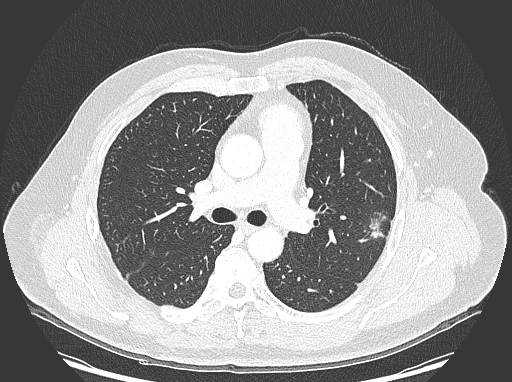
CT of the lungs with intravenous contrast, axial slice, lung window.
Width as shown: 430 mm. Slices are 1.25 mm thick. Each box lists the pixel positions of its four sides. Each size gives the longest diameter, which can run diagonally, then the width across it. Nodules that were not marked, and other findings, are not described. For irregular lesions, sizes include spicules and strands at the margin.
Findings: A lobulated or irregular solid lung nodule is seen in the left mid lung, peripheral; it measures about 2.1 x 1.8 cm on this slice. Position: left=369, top=216, right=387, bottom=238.